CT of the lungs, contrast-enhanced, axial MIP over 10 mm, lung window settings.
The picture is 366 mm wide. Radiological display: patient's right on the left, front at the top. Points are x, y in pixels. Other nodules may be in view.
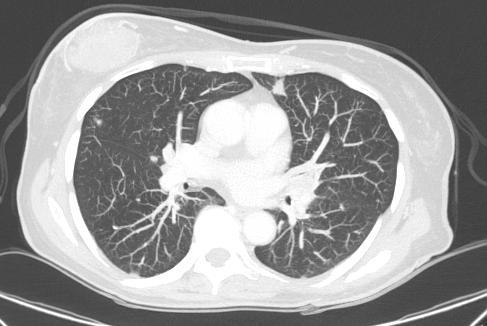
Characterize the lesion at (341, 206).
Lung nodule in the left mid lung, about 6 by 4 mm.
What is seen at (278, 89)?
Solid lung nodule in the mid zone of the left lung, anterior, about 16 by 12 mm.
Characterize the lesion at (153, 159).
Lung nodule in the right mid zone, about 7 mm.